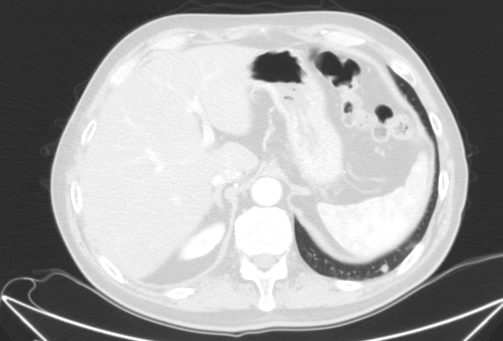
Chest CT, contrast-enhanced, transverse slice, lung window settings.
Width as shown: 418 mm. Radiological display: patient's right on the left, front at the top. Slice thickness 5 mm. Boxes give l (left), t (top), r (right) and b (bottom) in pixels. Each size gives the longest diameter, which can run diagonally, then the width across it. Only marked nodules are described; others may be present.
Description: There is a round nodule in the left basal lung, posterior, in contact with the chest wall pleura, measuring about 8 mm. Its bounding box is l=380, t=264, r=389, b=273.
Summary: Nodule in the left basal lung, 8 mm in average diameter.